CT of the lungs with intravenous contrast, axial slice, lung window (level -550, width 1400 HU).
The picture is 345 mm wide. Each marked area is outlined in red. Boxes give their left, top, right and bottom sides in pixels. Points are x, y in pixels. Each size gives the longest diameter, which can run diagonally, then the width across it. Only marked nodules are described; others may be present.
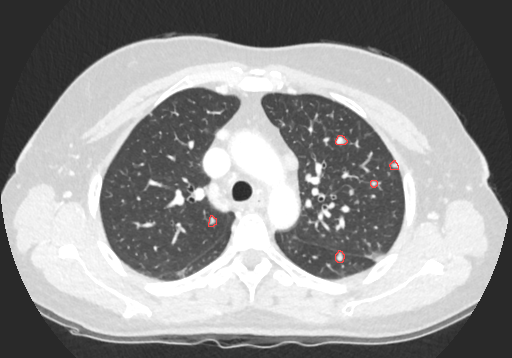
{"findings": "There are five pulmonary nodules on this slice. (1) Nodule, 6 by 4 mm, in the right upper lung, within left=209, top=216, right=215, bottom=225. (2) Nodule, 7 by 5 mm, in the left upper zone, posteriorly, within left=336, top=251, right=343, bottom=261. (3) 7 by 5 mm nodule in the left upper lung, anterior, away from the chest wall, within left=336, top=136, right=346, bottom=143. (4) 4 mm nodule in the left upper zone, at (373, 183). (5) 5 mm nodule in the upper zone of the left lung, abutting the pleura, within left=390, top=161, right=397, bottom=168.", "impression": "Multiple pulmonary nodules in both lungs, up to 7 mm here."}